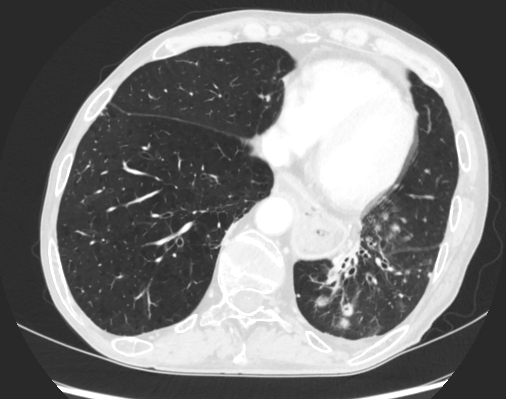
CT of the lungs with intravenous contrast, six axial slices from top to bottom, lung window settings.
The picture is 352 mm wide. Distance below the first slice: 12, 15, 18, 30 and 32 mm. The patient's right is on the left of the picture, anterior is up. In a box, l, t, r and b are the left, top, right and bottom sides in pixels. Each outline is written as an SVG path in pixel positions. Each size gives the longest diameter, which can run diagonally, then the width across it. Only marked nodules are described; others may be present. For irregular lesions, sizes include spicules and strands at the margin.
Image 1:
This slice shows at least four lesions. (1) 13 x 8 mm solid nodule in the left lung, posterior, within l=314, t=294, r=329, b=306. (2) Group of merging nodules or irregular mass, 32 x 13 mm, in the left lung, posteriorly, outline M350 255L344 258L343 254L332 261L334 266L329 271L327 283L337 282L335 287L328 288L333 289L332 296L341 287L339 279L344 268L350 265Z. (3) 11 x 8 mm solid nodule in the left lung, posterior, within l=339, t=317, r=350, b=330. (4) 10 x 9 mm solid nodule in the left lung, posterior, within l=342, t=304, r=353, b=315.
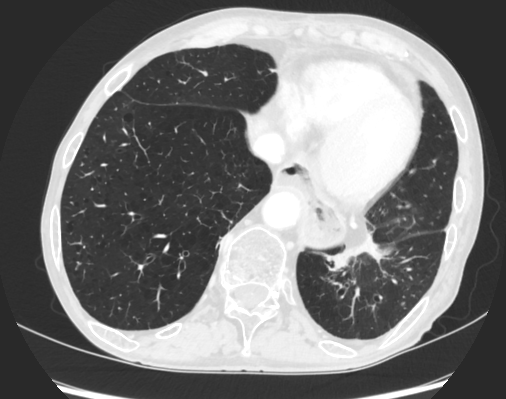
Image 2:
There is a nodule in the right lung, anteriorly, measuring about 6 x 3 mm. This slice passes near its upper edge. It lies within l=199, t=71, r=207, b=76.
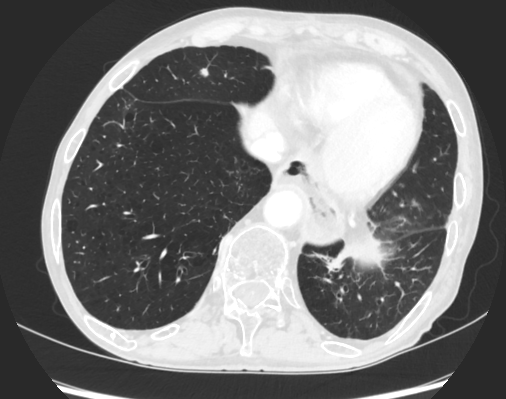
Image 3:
Nodule in the right lung, anteriorly, about 6 mm. Position: l=200, t=68, r=208, b=76.
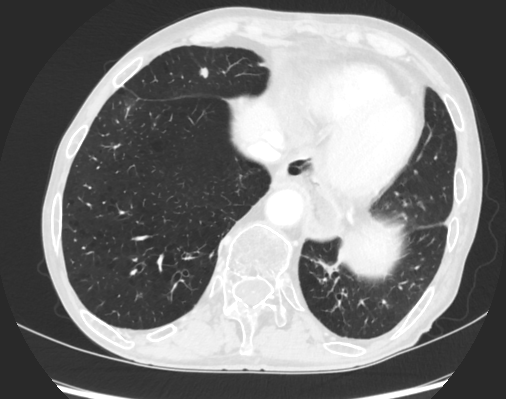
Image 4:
A nodule is seen in the right lung, anteriorly; it measures about 8 mm on this slice. Its bounding box is l=200, t=68, r=208, b=78.
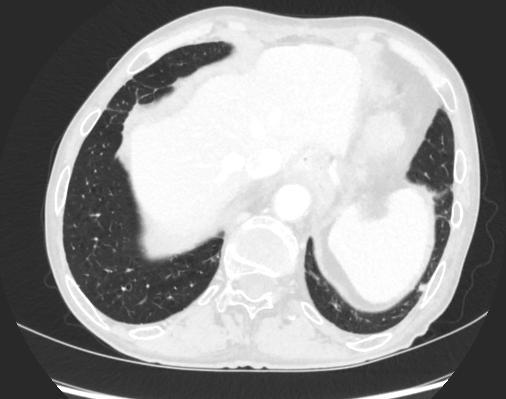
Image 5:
This slice shows a solid nodule of about 7 mm in the left lung, posterior. It lies within l=418, t=283, r=427, b=292.
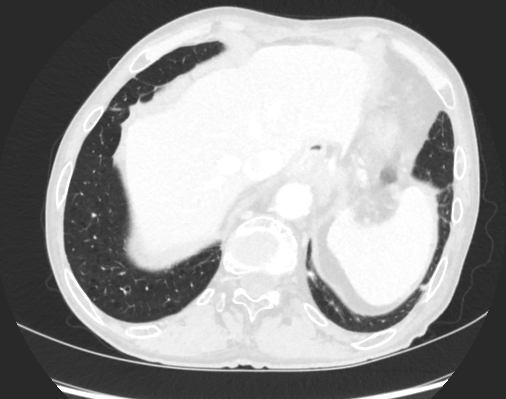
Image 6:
A solid nodule is seen in the left lung, posterior; it measures about 6 x 4 mm on this slice. It is larger on the slices above. Position: l=420, t=285, r=426, b=291.
Conclusion: These slices show multiple lesions in both lungs.